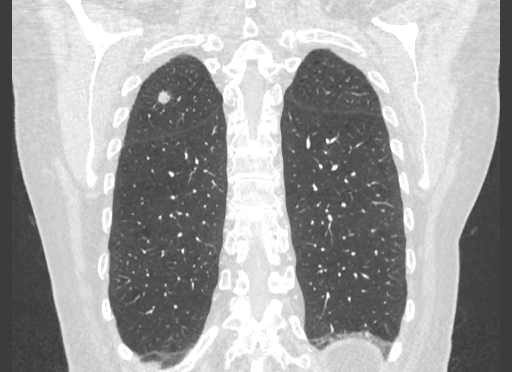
CT of the lungs, coronal reformat, lung window settings.
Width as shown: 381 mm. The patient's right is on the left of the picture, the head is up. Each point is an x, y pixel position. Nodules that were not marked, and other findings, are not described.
Solid nodule in the right upper lung, about 8 mm. It is dense throughout, with no ground-glass part. Location on the image: (164, 98).